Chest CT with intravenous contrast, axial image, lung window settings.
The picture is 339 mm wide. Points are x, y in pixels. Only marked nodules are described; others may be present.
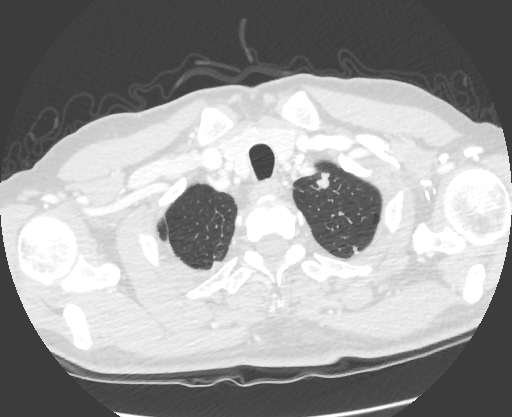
- Findings: A solid nodule is seen in the left upper lobe, peripheral; it measures about 1.0 x 0.9 cm on this slice.
- Appearance: It is dense throughout, with no ground-glass part.
- Position: (324, 183).